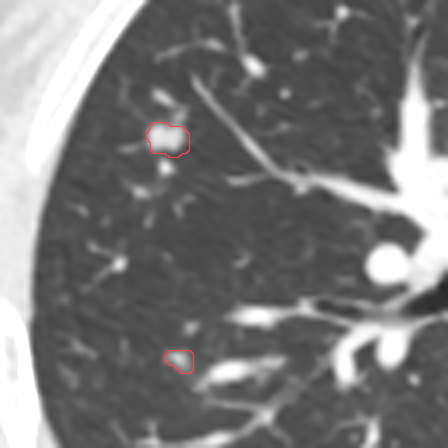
CT of the chest, enlarged transverse slice, lung window settings.
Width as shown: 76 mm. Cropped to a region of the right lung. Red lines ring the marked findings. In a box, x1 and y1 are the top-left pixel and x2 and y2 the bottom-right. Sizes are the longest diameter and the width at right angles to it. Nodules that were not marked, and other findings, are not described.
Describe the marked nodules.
There are two pulmonary nodules on this slice. (1) Solid pulmonary nodule, 7 mm, in the right lung, within x1=148 y1=124 x2=187 y2=155. (2) 5 mm pulmonary nodule in the right lung, away from the chest wall, within x1=166 y1=352 x2=191 y2=371.